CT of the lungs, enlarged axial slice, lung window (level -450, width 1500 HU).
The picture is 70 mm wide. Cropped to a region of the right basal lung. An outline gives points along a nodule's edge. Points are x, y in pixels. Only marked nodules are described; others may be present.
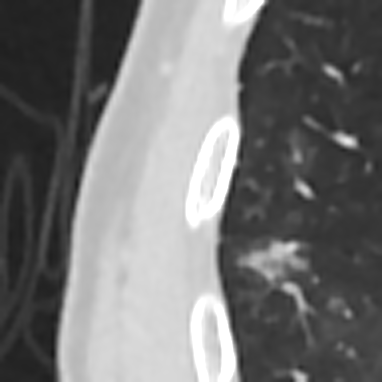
Findings: There is a solid nodule in the right basal lung, subpleural, measuring about 10 x 7 mm. Its edge follows 296,243 275,240 244,257 273,278 284,266 297,267 300,247.
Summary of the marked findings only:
Solid nodule in the basal zone of the right lung, 10 mm.